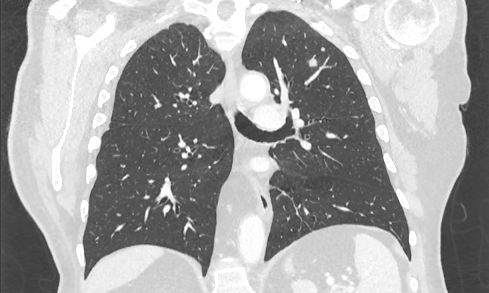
Thoracic CT, contrast-enhanced, coronal reformatted image, lung window settings.
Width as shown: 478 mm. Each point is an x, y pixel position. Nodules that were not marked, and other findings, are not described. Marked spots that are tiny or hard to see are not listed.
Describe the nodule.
This plane shows a pulmonary nodule of about 0.5 x 0.4 cm in the upper zone of the left lung.
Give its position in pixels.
Location on the image: (323, 48).